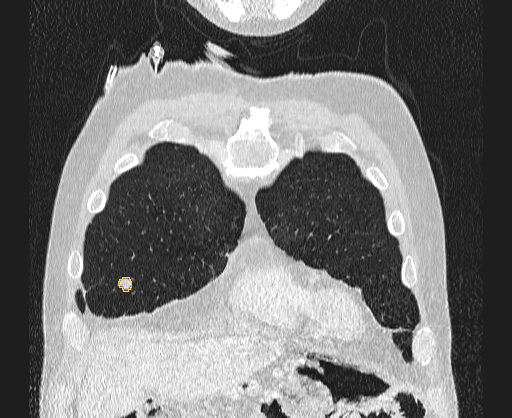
CT of the chest, coronal reconstruction, lung window.
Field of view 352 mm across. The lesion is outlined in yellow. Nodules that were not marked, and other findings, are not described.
{"findings": "A solid nodule is seen in the right lower lung; it measures about 9 mm on this plane.", "appearance": "It is dense throughout, with no ground-glass part.", "impression": "Lower zone of the right lung: solid nodule, mean diameter 9 mm."}